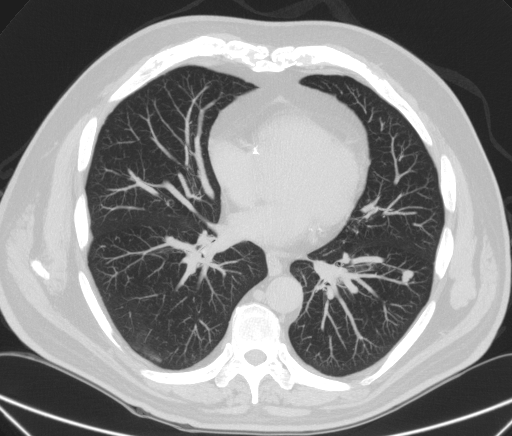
CT of the lungs, axial maximum intensity projection, 11 mm slab, lung window (level -450, width 1500 HU).
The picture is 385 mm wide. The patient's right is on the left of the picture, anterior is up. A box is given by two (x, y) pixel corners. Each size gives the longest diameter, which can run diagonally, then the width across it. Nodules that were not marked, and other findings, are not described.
Description: Solid nodule in the left lung, about 1.1 x 0.9 cm. Location on the image: (402, 269)-(413, 282).
Impression: 1.1 cm solid nodule in the left lung.